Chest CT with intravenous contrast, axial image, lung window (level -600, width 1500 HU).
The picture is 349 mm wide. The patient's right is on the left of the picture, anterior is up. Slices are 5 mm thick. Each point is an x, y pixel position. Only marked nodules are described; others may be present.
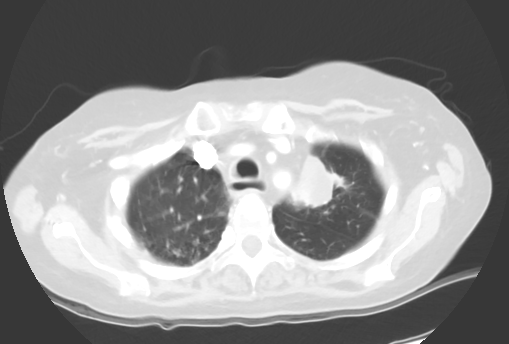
{"findings": "This slice shows a solid mass of about 36 x 31 mm in the left lung.", "appearance": "It is of uniform soft-tissue density and hides the vessels within it.", "position": "(315, 188)."}